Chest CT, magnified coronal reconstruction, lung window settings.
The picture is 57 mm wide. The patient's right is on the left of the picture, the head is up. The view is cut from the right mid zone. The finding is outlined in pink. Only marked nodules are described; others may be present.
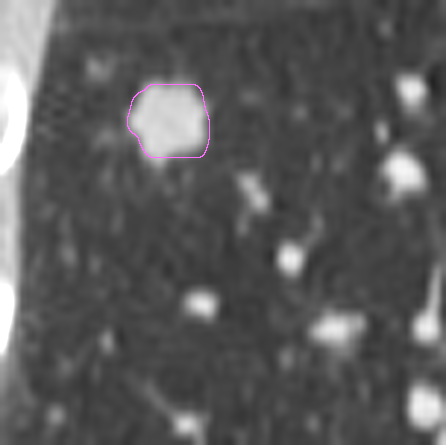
Description: This plane shows a round solid nodule of about 1.1 x 1.0 cm in the mid zone of the right lung.
Impression: 1.1 cm solid nodule in the right mid lung.